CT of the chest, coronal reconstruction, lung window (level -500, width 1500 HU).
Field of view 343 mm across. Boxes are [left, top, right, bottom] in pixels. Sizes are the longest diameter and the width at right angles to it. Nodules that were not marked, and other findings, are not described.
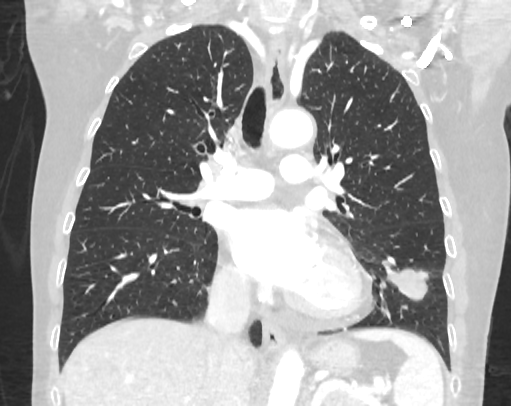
Findings: There is a solid pulmonary nodule in the left lower lung, measuring about 29 x 22 mm. Position: [388, 268, 427, 301].
Impression: 29 mm solid pulmonary nodule in the lower zone of the left lung.